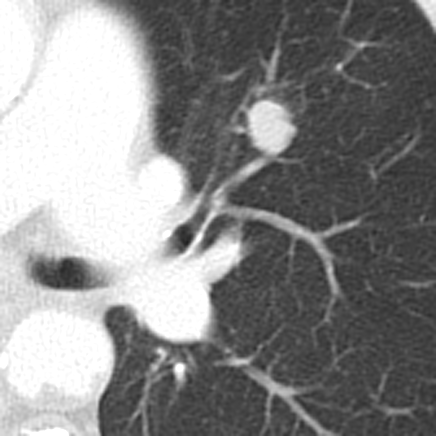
CT of the chest, enlarged axial slice, lung window.
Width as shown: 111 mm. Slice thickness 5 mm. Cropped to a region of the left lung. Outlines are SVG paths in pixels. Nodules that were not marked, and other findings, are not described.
- Findings: This slice shows a solid lung nodule of about 15 x 13 mm in the left lung.
- Position: Its edge follows M252 107L249 126L252 146L265 157H281L292 149L295 134L289 114L273 104Z.